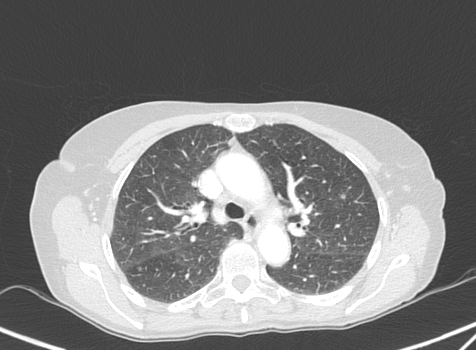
CT of the lungs with intravenous contrast, series of six axial images, cranial to caudal, lung window settings.
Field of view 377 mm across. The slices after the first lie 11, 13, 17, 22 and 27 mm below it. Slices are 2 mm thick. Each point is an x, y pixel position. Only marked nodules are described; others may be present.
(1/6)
There is a nodule in the left lung, surrounded by aerated lung, measuring about 5 mm. Position: (343, 197).
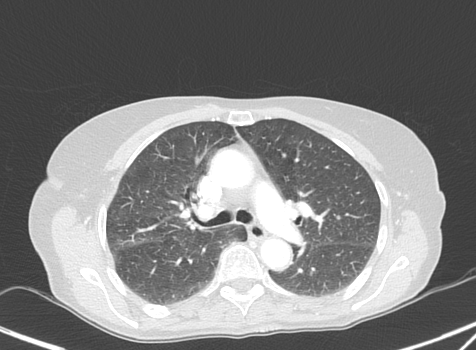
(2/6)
A nodule is seen in the left lung; it measures about 3 mm on this slice. It lies at (338, 218).
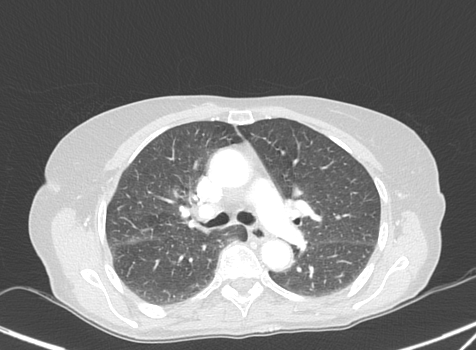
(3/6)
Nodule in the left lung, surrounded by aerated lung, about 5 mm. Position: (338, 217).
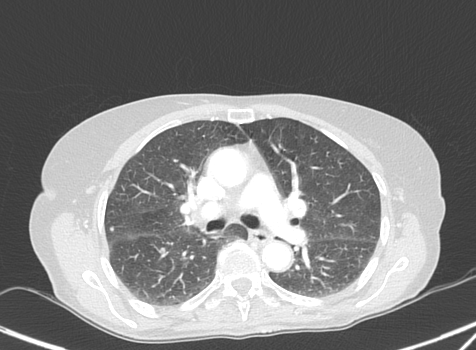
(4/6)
A nodule is seen in the right mid zone, close to the pleura; it measures about 4 mm on this slice. It lies about 4 mm from the chest wall pleura. Location on the image: (112, 229).
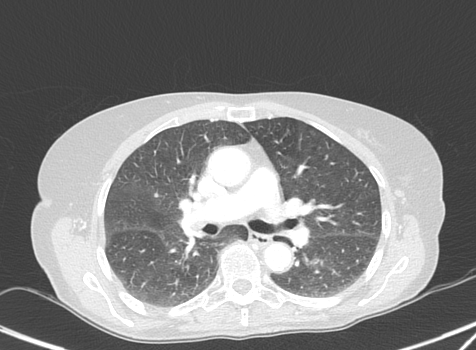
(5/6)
There is a nodule in the right mid zone, away from the chest wall, measuring about 5 mm. Location on the image: (156, 195).
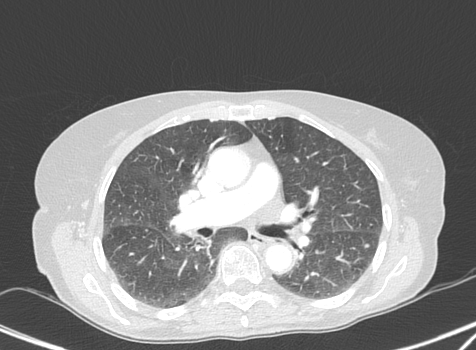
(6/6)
There are three pulmonary nodules on this slice. (1) Nodule, 3 mm, in the mid zone of the right lung, away from the chest wall, at (147, 231). (2) Nodule, 4 mm, in the left mid lung, posteriorly, away from the chest wall, at (317, 252). (3) Nodule, 5 mm, in the left mid zone, peripheral, at (366, 245).
Conclusion: Multiple pulmonary nodules in both lungs.